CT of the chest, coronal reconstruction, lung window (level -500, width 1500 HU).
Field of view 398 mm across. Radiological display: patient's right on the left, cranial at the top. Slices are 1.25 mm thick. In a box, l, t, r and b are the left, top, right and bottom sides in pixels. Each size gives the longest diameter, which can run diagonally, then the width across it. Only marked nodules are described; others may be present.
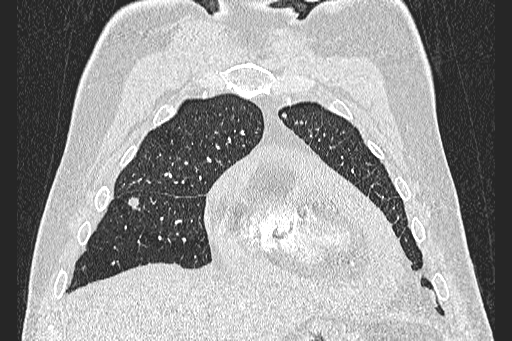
On this image: This plane shows a solid nodule of about 7 mm in the right lung. Its bounding box is l=129, t=198, r=138, b=206.
Summary: Right lung: solid nodule, 7 mm in average diameter.